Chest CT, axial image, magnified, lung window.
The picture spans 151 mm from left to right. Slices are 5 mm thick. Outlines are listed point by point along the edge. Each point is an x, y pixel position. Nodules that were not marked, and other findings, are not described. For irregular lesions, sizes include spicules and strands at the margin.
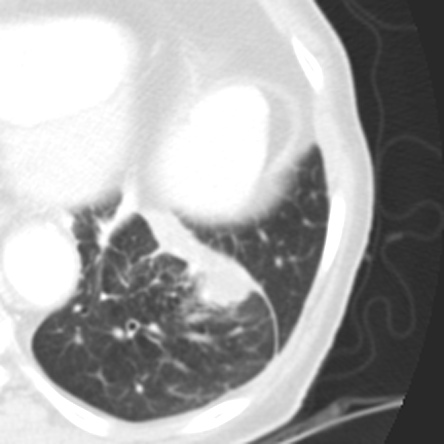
This slice shows a solid mass of about 5.0 x 1.9 cm in the lung. Its edge follows (140, 210) (158, 241) (154, 255) (181, 260) (204, 301) (225, 309) (243, 303) (251, 291) (262, 290) (239, 263) (199, 242) (171, 212).